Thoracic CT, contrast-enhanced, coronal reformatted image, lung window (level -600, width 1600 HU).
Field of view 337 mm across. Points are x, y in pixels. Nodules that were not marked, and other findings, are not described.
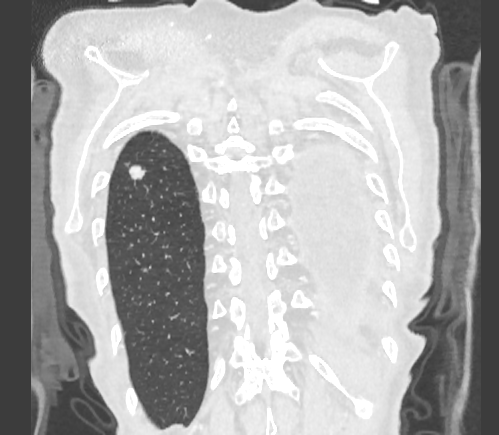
Findings: A solid nodule is seen in the right lung; it measures about 11 x 10 mm on this plane. It is of uniform soft-tissue density and hides the vessels within it. It lies at (137, 173).
Conclusion: Right lung: solid nodule, 11 mm.